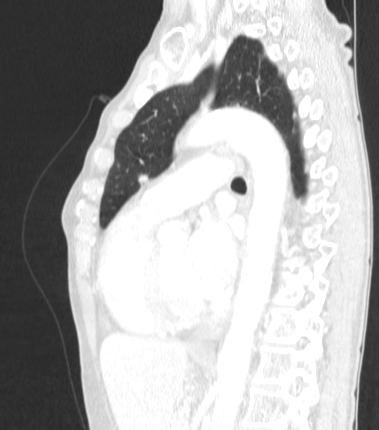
Chest CT with intravenous contrast, sagittal reformat, lung window (level -550, width 1400 HU).
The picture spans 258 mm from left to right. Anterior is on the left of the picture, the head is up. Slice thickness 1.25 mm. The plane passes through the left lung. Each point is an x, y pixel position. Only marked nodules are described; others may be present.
There is a solid pulmonary nodule in the left lung, anterior, measuring about 7 mm. It is of uniform soft-tissue density and hides the vessels within it. Position: (143, 179).